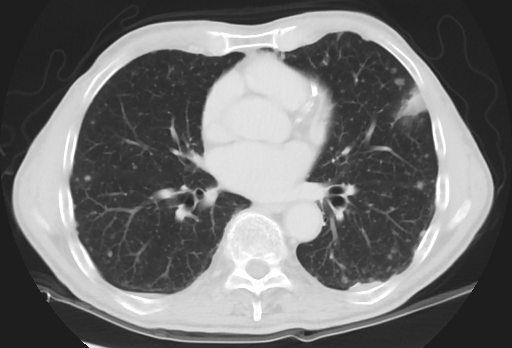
CT of the lungs with intravenous contrast, axial image, lung window (level -450, width 1500 HU).
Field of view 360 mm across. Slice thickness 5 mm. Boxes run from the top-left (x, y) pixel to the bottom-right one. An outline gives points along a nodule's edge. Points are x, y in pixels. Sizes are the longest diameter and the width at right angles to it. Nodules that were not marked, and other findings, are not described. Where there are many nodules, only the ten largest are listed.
Findings: This slice shows 12 pulmonary lesions. (1) 6 mm nodule in the right lung, within (83, 174) to (91, 182). (2) 6 mm nodule in the right lung, posteriorly, within (107, 250) to (113, 258). (3) 6 x 4 mm nodule in the left lung, posterior, at (344, 280). (4) 26 x 8 mm elongated opacity in the left lung, posteriorly, outline 383,284 378,280 369,279 366,282 354,284 348,287 347,290 366,290 375,288. (5) 7 x 5 mm nodule in the left lung, anterior, close to the pleura, within (390, 67) to (398, 75). (6) Nodule, 9 mm, in the left lung, anterior, subpleural, within (394, 77) to (405, 88). (7) 33 x 20 mm mass in the left lung, outline 416,86 413,88 412,92 401,102 393,126 407,119 417,117 423,113 426,114 427,107 425,101. (8) Nodule, 7 x 5 mm, in the left lung, peripheral, within (417, 181) to (423, 191). (9) Nodule, 8 x 4 mm, in the left lung, posteriorly, within (420, 228) to (426, 239). (10) 5 mm nodule in the left lung, peripheral, within (423, 152) to (429, 159).
IMPRESSION: 12 pulmonary lesions in both lungs, the largest 33 mm on this slice.